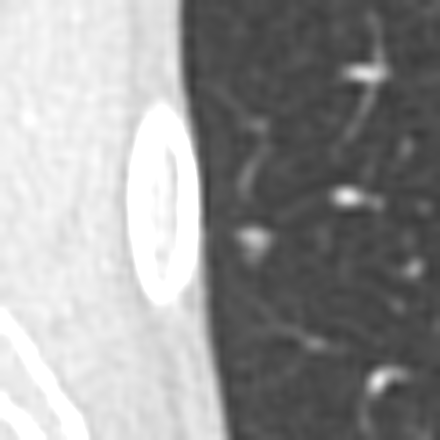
Chest CT, transverse slice, magnified, lung window.
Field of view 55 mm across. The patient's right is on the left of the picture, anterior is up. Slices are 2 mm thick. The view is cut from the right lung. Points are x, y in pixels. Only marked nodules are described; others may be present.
Description: Nodule in the right lung, close to the pleura, about 0.6 x 0.6 cm. Position: (257, 242).